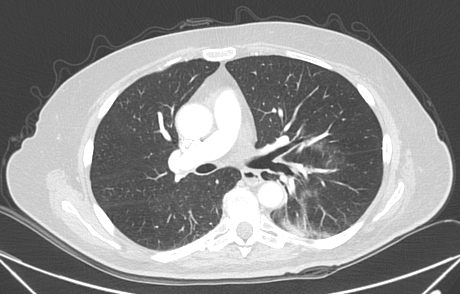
CT of the chest, transverse slice through the mid lungs, lung window.
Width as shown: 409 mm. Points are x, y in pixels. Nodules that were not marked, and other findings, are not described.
- Findings: There is a nodule in the mid zone of the right lung, measuring about 3 mm. It is larger on the slices above.
- Position: (209, 183).